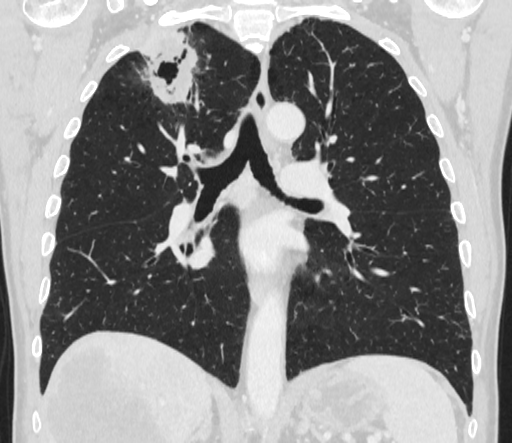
CT of the chest, coronal reformatted image, lung window (level -450, width 1500 HU).
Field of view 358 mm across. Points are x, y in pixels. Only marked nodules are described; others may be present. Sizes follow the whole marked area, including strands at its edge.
{"findings": "A mass is seen in the right apical zone; it measures about 36 by 25 mm in its largest part on this plane. On this plane it appears as two separate parts.", "position": "(169, 44).", "impression": "Mass in the right apical lung, 36 mm."}